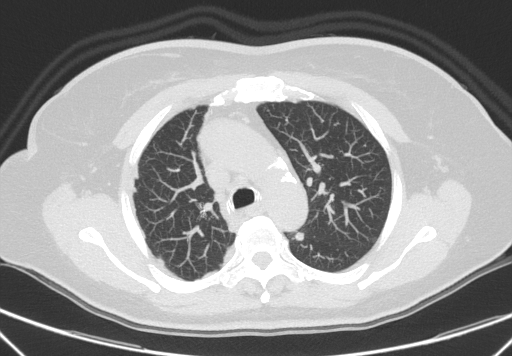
CT of the chest, axial MIP over 8 mm, lung window (level -500, width 1500 HU).
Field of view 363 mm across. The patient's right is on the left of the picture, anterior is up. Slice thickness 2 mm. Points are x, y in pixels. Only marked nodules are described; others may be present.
Findings: There is a solid pulmonary nodule in the left upper zone, posteriorly, measuring about 1.0 x 0.7 cm. Location on the image: (300, 237).
Conclusion: 1.0 cm solid pulmonary nodule in the upper zone of the left lung.